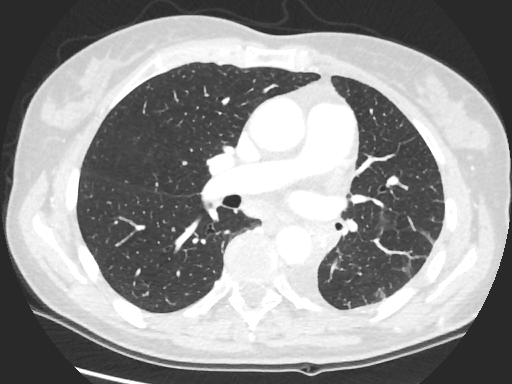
CT of the chest, contrast-enhanced, transverse slice, lung window settings.
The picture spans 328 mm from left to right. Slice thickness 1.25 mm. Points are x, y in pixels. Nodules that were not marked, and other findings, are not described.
FINDINGS: Three nodules are seen on this slice. (1) 3 mm pulmonary nodule in the right mid lung, away from the chest wall, at (157, 183). (2) Pulmonary nodule, 3 mm, in the mid zone of the right lung, at (174, 229). (3) 3 mm pulmonary nodule in the mid zone of the right lung, away from the chest wall, at (184, 162).
Summary: Multiple pulmonary nodules in the right lung, up to 3 mm here.